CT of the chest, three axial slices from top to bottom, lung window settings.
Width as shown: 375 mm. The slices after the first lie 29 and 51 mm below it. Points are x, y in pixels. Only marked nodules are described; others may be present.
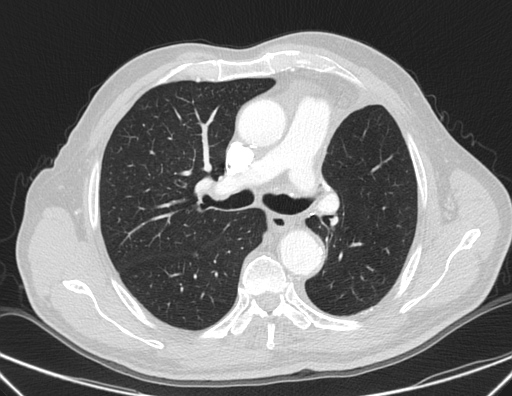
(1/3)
No nodule is recorded at this level.
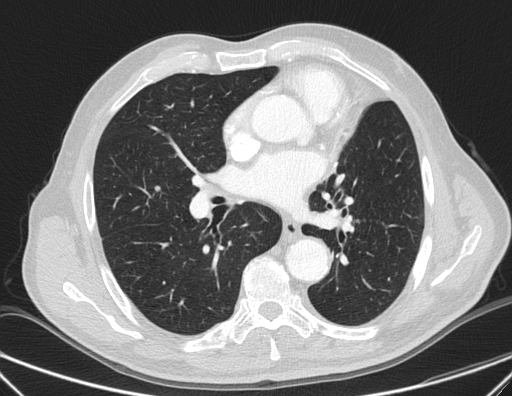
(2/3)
There is a lung nodule in the right mid lung, surrounded by aerated lung, measuring about 6 mm. It lies at (158, 189).
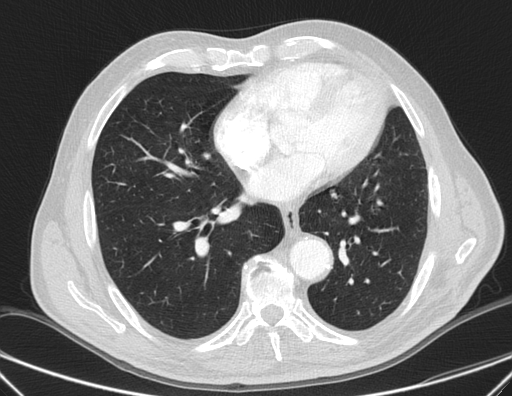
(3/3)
No nodule is marked on this slice.
IMPRESSION: Lung nodule in the right mid zone. It is 6 mm at its widest and spans 5 mm craniocaudally.